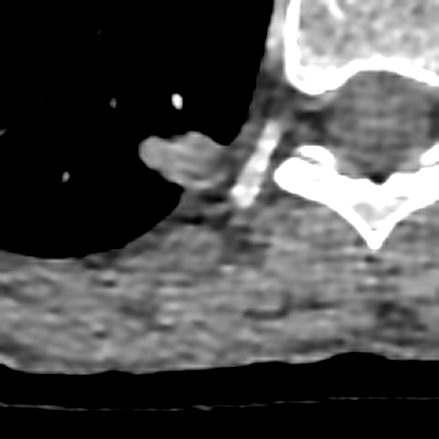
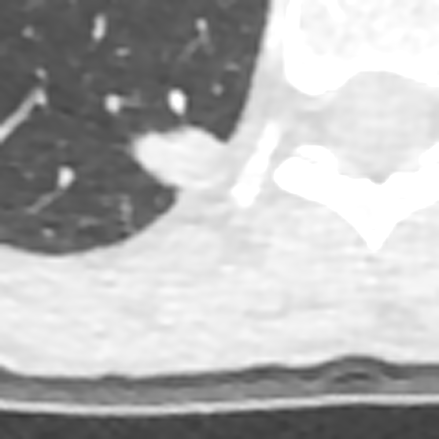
Chest CT, several views of one nodule.
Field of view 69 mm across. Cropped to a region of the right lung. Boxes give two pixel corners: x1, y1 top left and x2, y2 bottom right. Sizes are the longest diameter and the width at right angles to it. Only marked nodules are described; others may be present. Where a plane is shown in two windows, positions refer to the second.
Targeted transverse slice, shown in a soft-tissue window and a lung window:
This slice shows a solid nodule of about 1.4 x 1.0 cm in the right lung. It is dense throughout, with no ground-glass part. On the soft-tissue window it remains visible, about 40 HU. Location on the image: x1=133 y1=129 x2=224 y2=191.
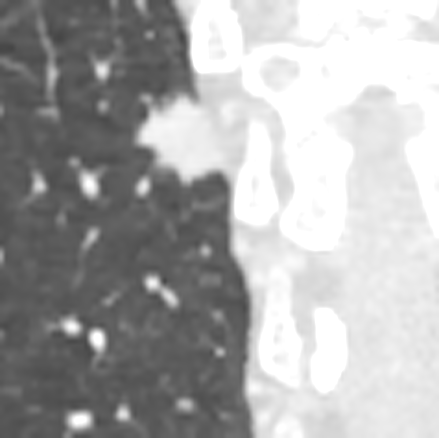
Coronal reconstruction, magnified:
A solid nodule is seen in the right lung; it measures about 1.4 x 1.1 cm on this plane. Location on the image: x1=140 y1=102 x2=221 y2=170.
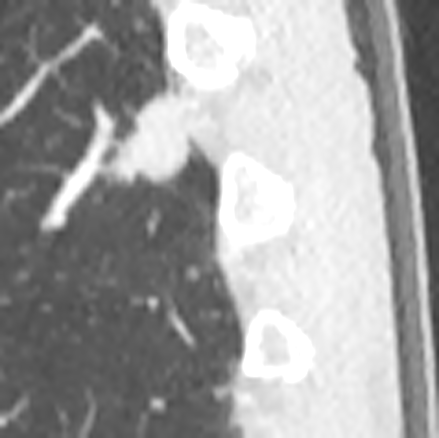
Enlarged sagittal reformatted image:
There is a solid nodule in the right lung, measuring about 1.3 x 1.1 cm. It lies within x1=125 y1=102 x2=192 y2=170.
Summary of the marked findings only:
Solid nodule in the right lung. It has a volume of about 750 mm³ and a craniocaudal extent of 11 mm.